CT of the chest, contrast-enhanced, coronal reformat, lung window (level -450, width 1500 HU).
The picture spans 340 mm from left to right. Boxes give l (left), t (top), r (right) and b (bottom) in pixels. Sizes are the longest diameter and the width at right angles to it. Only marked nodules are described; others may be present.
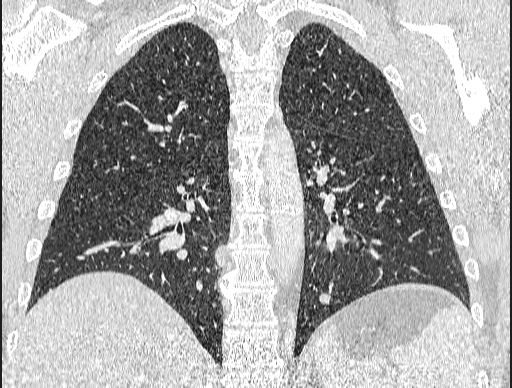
- Findings: Two nodules are seen on this plane. (1) Solid lung nodule, 16 x 9 mm, in the right lower lobe, within l=215, t=245, r=226, b=268. (2) 8 mm solid lung nodule in the left lower lobe, within l=320, t=294, r=330, b=304.
- Impression: Multiple pulmonary nodules in both lungs, up to 16 mm here.